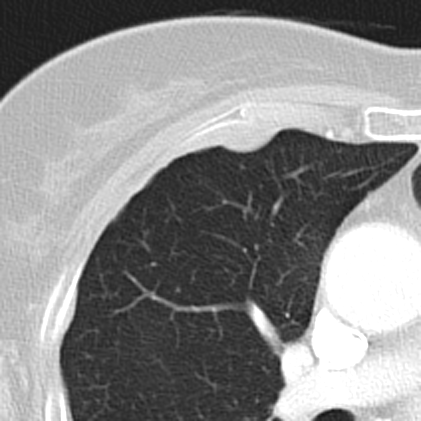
Thoracic CT, series of six enlarged axial images, cranial to caudal, lung window settings.
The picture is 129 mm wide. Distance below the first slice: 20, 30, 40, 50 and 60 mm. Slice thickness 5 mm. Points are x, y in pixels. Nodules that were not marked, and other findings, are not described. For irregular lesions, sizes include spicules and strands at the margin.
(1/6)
This slice shows an elongated, band-like lesion of about 2.6 x 0.6 cm in the lung.
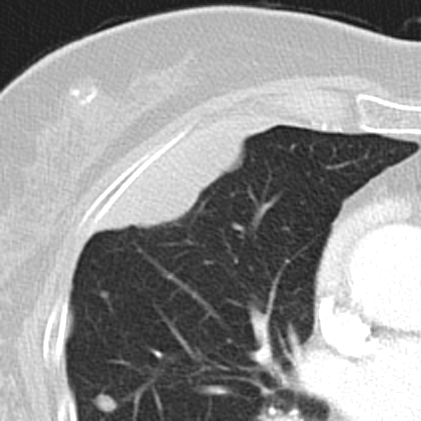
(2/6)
There are two pulmonary lesions on this slice. (1) 0.8 x 0.6 cm nodule, subpleural, at (106, 403). (2) Elongated opacity, 6.4 x 2.0 cm, abutting the pleura, at (169, 190).
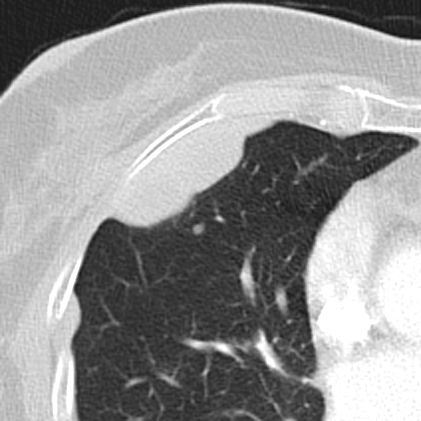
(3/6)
Two lesions are seen on this slice. (1) Solid lesion, 5.7 x 1.9 cm, abutting the pleura, at (194, 167). (2) 0.4 x 0.3 cm nodule, surrounded by aerated lung, at (199, 231).
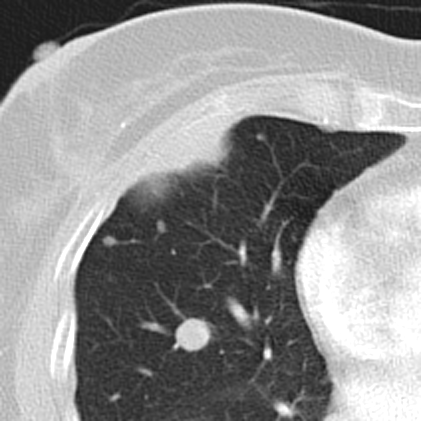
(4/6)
This slice shows four pulmonary lesions. (1) Nodule, 0.4 x 0.3 cm, at (109, 240). (2) Nodule, 0.4 x 0.3 cm, at (161, 227). (3) 4.1 x 1.5 cm solid lesion, at (209, 147). (4) 1.1 x 1.0 cm solid nodule, surrounded by aerated lung, at (192, 333).
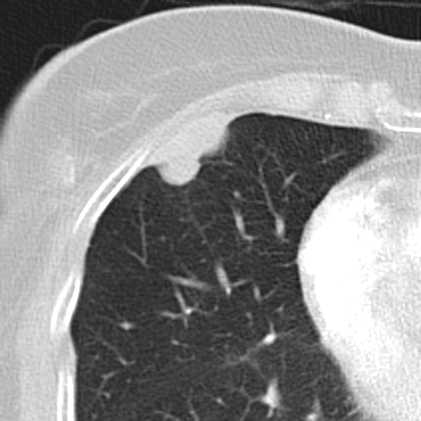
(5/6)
There is a solid lesion in the lung, measuring about 3.1 x 1.4 cm.
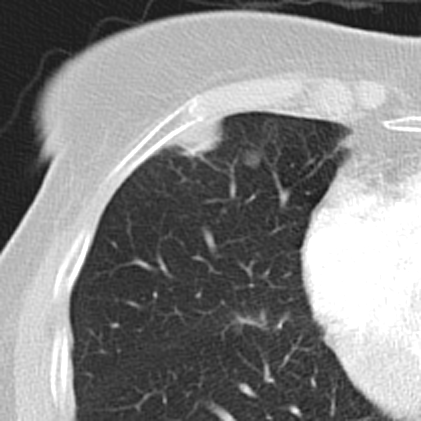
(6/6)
This slice shows at least two nodules. (1) 2.8 x 1.4 cm irregular nodule or cluster of touching nodules, at (218, 136). (2) 0.5 x 0.4 cm nodule, at (346, 143).
IMPRESSION: Multiple pulmonary lesions.